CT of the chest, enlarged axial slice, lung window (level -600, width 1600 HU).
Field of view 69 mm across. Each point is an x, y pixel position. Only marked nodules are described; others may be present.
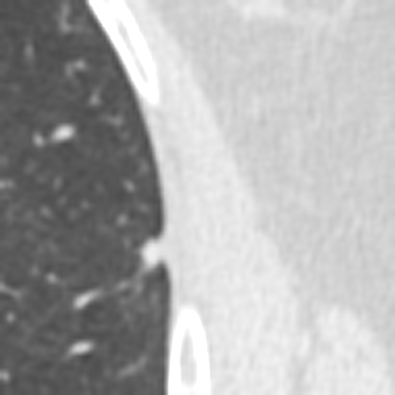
Solid nodule in the lung, about 5 mm. It is larger on the slices below. Position: (155, 251).